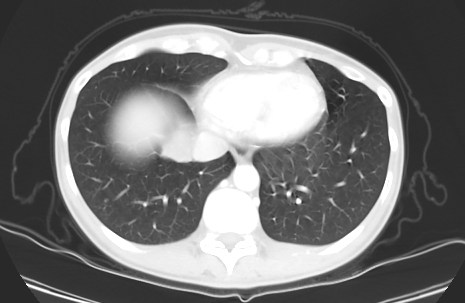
Chest CT with intravenous contrast, series of seven axial images, cranial to caudal, lung window.
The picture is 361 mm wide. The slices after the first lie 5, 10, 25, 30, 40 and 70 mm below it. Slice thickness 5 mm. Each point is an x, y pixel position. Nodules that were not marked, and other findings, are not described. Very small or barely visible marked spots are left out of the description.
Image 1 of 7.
There is a solid mass in the lower zone of the right lung, measuring about 38 x 28 mm. It is of uniform soft-tissue density and hides the vessels within it. It lies at (178, 147).
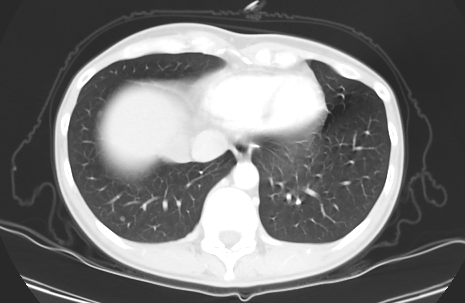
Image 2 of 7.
This slice shows two pulmonary nodules. (1) 5 mm nodule in the right basal zone, posterior, at (123, 218). (2) 28 x 24 mm solid nodule in the lower zone of the right lung, at (177, 149).
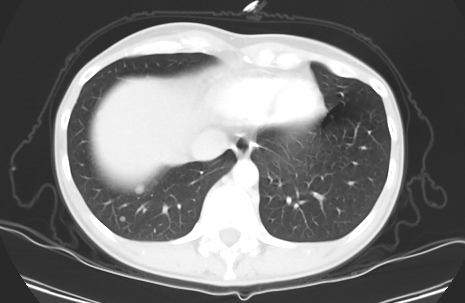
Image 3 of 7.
Three nodules are seen on this slice. (1) Nodule, 4 mm, in the right basal zone, posteriorly, at (123, 219). (2) Nodule, 8 x 6 mm, in the right basal zone, posterior, at (140, 189). (3) 20 x 9 mm solid nodule in the right lower zone, at (175, 158).
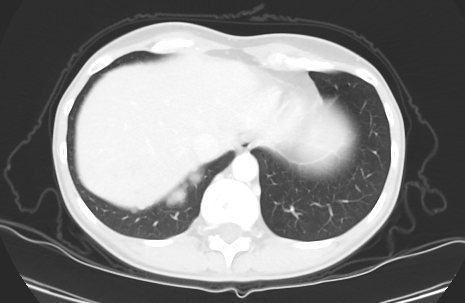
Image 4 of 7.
Nodule in the right basal lung, posteriorly, about 5 mm. It lies at (133, 210).
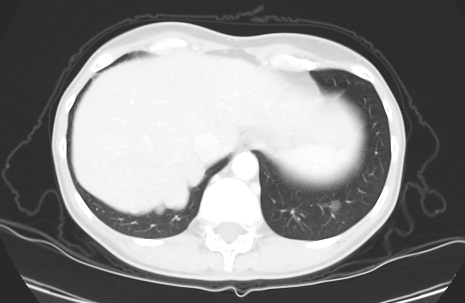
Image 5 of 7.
There is a nodule in the left basal zone, posteriorly, measuring about 10 x 9 mm. It lies at (334, 206).
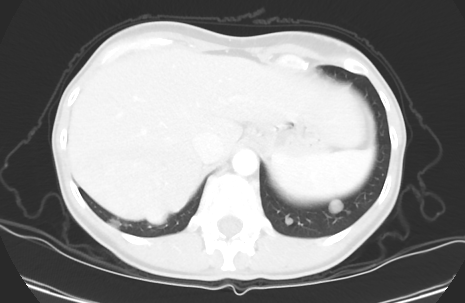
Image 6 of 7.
At least four nodules are seen on this slice. (1) 11 x 6 mm nodule in the right basal zone, at (115, 223). (2) 5 mm nodule in the left basal lung, posteriorly, subpleural, at (289, 221). (3) 13 x 10 mm nodule in the basal zone of the left lung, posteriorly, at (335, 207). (4) Nodule, 3 mm, in the basal zone of the left lung, posterior, subpleural, at (349, 212).
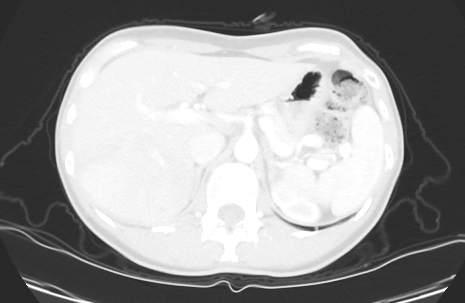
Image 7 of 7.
A nodule is seen in the left basal lung, abutting the pleura; it measures about 3 mm on this slice. Location on the image: (317, 228).
Summary: These slices show multiple lesions in both lungs.